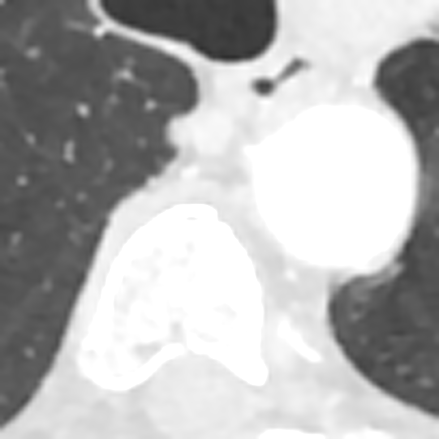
Thoracic CT, series of four enlarged axial images, cranial to caudal, lung window settings.
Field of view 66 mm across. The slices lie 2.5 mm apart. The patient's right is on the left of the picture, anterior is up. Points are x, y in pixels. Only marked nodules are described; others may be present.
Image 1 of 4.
This slice shows a solid lesion of about 0.6 x 0.3 cm in the lung. It is larger on the slices below. Position: (180, 131).
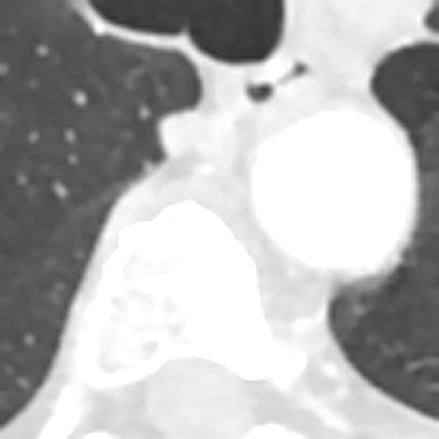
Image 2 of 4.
There is a solid lesion in the lung, measuring about 0.8 x 0.5 cm. This slice passes near its upper edge. Location on the image: (179, 130).
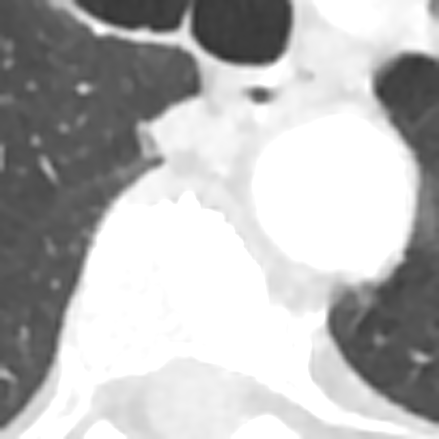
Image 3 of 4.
This slice shows a solid lesion of about 1.0 x 0.6 cm in the lung.
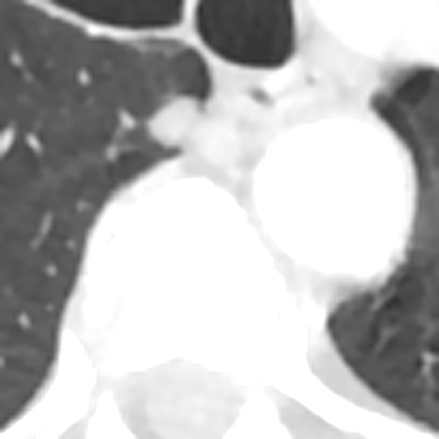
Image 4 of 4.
There is a solid lesion in the lung, measuring about 0.9 x 0.6 cm. Position: (175, 125).
Conclusion: Solid lesion in the lung, up to 1.0 cm on these images.